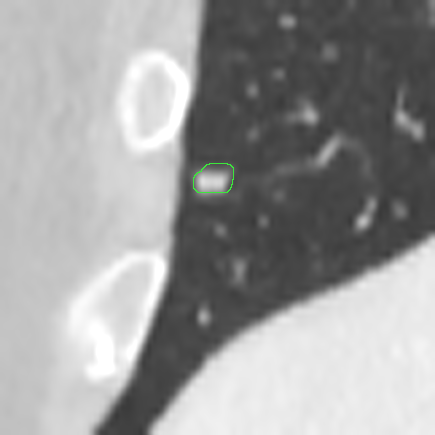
CT of the lungs, targeted sagittal reconstruction, lung window (level -500, width 1500 HU).
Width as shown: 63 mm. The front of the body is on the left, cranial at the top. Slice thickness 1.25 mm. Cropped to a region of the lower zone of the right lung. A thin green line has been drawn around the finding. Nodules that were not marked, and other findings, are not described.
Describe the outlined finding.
A nodule is seen in the right lower lung; it measures about 0.6 x 0.4 cm on this plane.